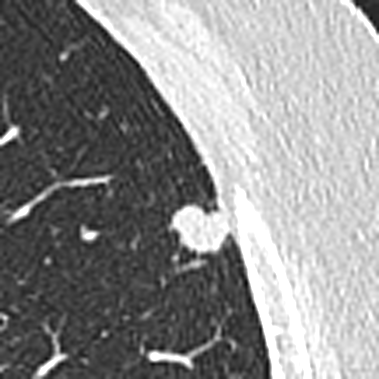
Thoracic CT, targeted axial slice, lung window settings.
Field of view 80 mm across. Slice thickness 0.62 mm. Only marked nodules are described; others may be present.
This slice shows a solid nodule of about 1.3 x 1.1 cm in the lung. It is of uniform soft-tissue density and hides the vessels within it.